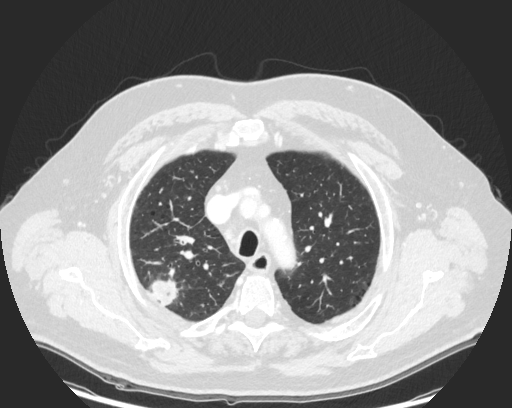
CT of the lungs, axial image, lung window (level -550, width 1400 HU).
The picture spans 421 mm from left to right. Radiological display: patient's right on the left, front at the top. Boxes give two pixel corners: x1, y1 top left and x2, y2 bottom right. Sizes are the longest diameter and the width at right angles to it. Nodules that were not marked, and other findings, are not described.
- Findings: There is a solid nodule in the right upper zone, posteriorly, in contact with the chest wall pleura, measuring about 2.4 x 2.2 cm.
- Appearance: It is dense throughout, with no ground-glass part.
- Position: x1=151 y1=278 x2=177 y2=306.